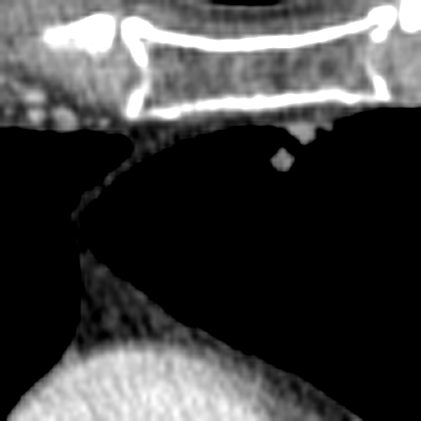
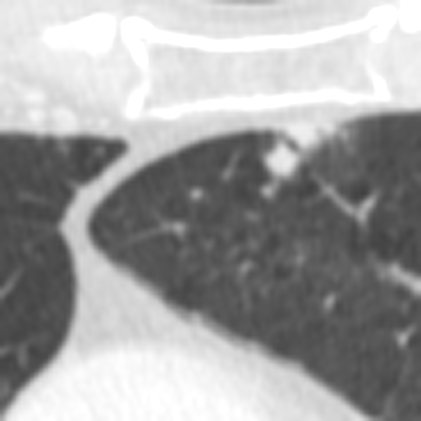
Thoracic CT, magnified axial slice, shown in a soft-tissue window and a lung window.
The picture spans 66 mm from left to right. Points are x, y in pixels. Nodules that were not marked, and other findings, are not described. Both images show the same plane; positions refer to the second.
On this image: This slice shows a solid nodule of about 8 x 5 mm in its largest part in the lung. It is cut in two separate parts on this slice. It is dense throughout, with no ground-glass part. It lies at (309, 137).
Summary: Solid nodule in the lung, 6 mm in average diameter.